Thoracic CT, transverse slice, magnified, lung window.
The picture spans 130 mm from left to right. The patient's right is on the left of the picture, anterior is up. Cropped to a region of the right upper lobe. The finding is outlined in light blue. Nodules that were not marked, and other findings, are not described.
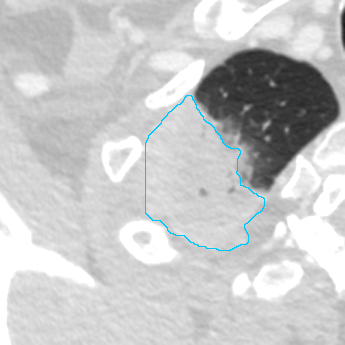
There is a solid mass in the right upper lobe, measuring about 5.9 x 4.3 cm.